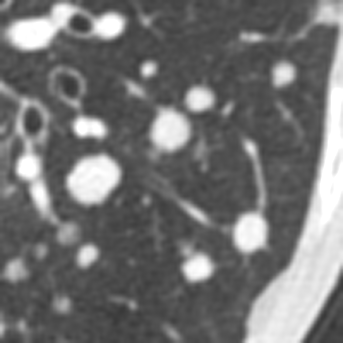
Chest CT, six enlarged axial slices from top to bottom, lung window (level -600, width 1500 HU).
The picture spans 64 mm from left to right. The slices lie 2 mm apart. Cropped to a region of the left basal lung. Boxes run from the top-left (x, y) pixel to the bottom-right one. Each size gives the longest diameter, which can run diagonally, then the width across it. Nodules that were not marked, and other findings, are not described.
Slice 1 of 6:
Solid pulmonary nodule in the left basal lung, about 9 x 7 mm. Location on the image: (151, 104) to (188, 153).
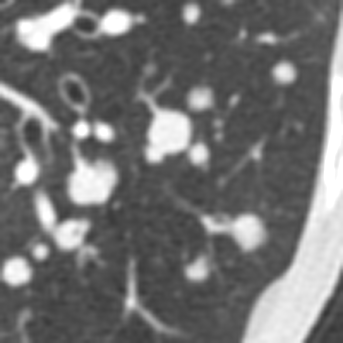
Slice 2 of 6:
About 9 mm here. Location on the image: (151, 110) to (191, 150).
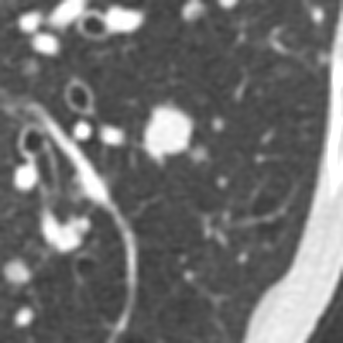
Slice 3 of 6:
It measures about 9 mm on this slice. Its bounding box is (147, 110) to (191, 153).
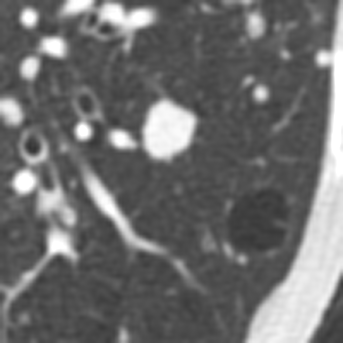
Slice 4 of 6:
The pulmonary nodule measures about 11 x 9 mm here. It is dense throughout, with no ground-glass part. It lies within (144, 103) to (197, 160).
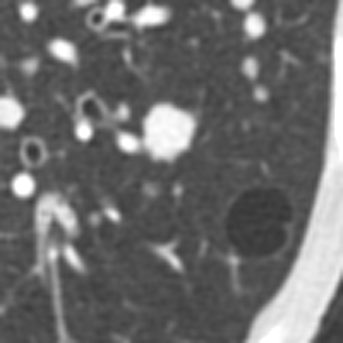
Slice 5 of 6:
It measures about 11 x 10 mm on this slice. Location on the image: (144, 106) to (194, 163).
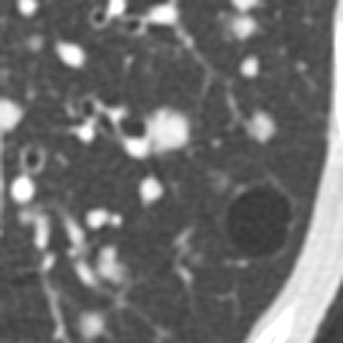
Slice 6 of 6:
At this level it is about 8 mm. Position: (151, 110) to (188, 150).
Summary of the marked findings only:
Solid pulmonary nodule in the basal zone of the left lung. It is 11 x 10 mm at its widest and spans 13 mm craniocaudally.